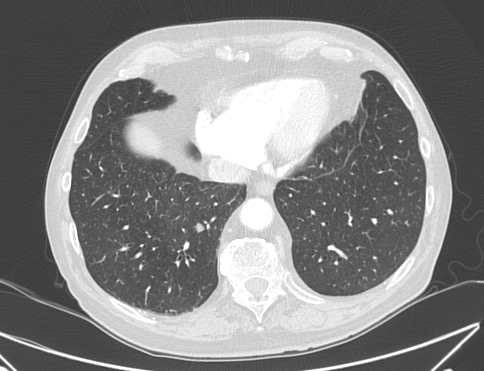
CT of the chest with intravenous contrast, axial slice, lung window (level -600, width 1600 HU).
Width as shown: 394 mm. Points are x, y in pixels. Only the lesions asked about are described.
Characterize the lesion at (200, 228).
Round solid nodule in the basal zone of the right lung, surrounded by aerated lung, about 0.7 x 0.7 cm.